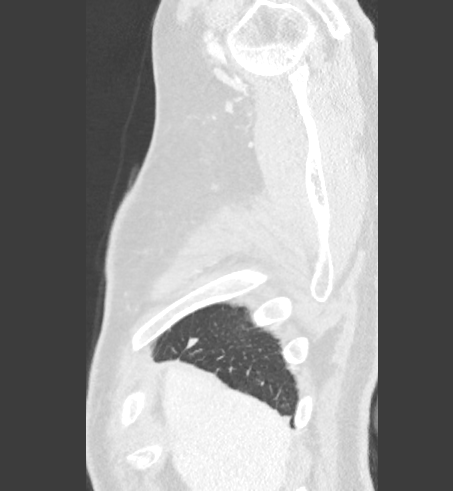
Thoracic CT, sagittal reformatted image, lung window.
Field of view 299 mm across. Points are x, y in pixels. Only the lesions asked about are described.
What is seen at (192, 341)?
Ovoid nodule in the lower zone, about 8 x 5 mm.